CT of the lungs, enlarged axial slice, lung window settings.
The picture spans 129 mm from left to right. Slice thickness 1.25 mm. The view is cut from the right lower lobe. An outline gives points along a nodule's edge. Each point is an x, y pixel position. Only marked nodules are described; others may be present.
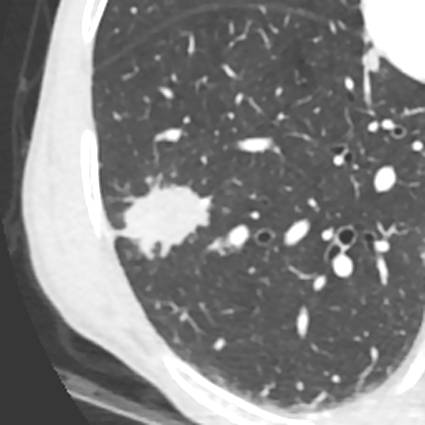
{"findings": "Two nodules are seen on this slice. (1) Solid nodule, 27 x 18 mm, in the right lower lobe, outline 207,199 181,186 161,188 135,199 123,211 121,221 137,247 143,250 167,248 182,242 196,227 206,222. (2) 7 x 5 mm nodule in the right lung, outline 372,48 371,52 366,52 364,64 375,70 378,52."}